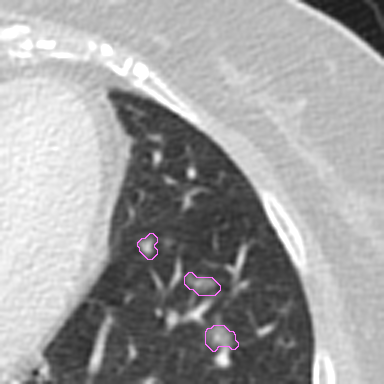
Thoracic CT, enlarged axial slice, lung window.
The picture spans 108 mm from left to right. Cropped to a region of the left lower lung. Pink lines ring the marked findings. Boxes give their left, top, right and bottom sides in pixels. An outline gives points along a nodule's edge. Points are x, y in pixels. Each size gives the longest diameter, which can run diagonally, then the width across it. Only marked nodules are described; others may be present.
On this image: Three nodules are seen on this slice. (1) Pulmonary nodule, 6 mm, in the left lung, within left=139, top=235, right=155, bottom=257. (2) Pulmonary nodule, 10 x 5 mm, in the left lower lung, outline (186, 277) (186, 283) (199, 293) (214, 293) (218, 289) (211, 279) (196, 279) (191, 274). (3) 9 x 7 mm pulmonary nodule in the left lung, away from the chest wall, outline (207, 332) (207, 343) (213, 349) (218, 344) (236, 345) (232, 333) (223, 327) (214, 327).
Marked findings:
Multiple pulmonary nodules, up to 10 mm here.